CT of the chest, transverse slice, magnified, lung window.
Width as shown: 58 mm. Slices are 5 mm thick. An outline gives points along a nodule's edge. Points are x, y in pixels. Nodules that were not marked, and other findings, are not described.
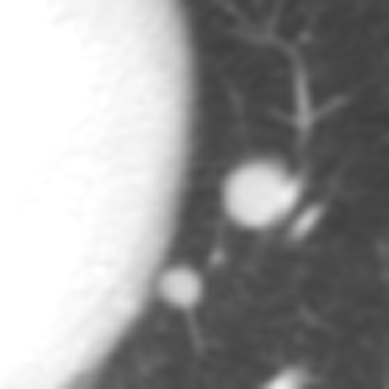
There are two pulmonary nodules on this slice. (1) Nodule, 0.8 x 0.7 cm, outline 177,261 162,274 161,289 179,309 190,310 204,297 205,278 192,262. (2) 1.2 x 1.1 cm solid nodule, away from the chest wall, outline 253,156 223,180 222,205 240,231 269,232 293,202 293,169 269,156.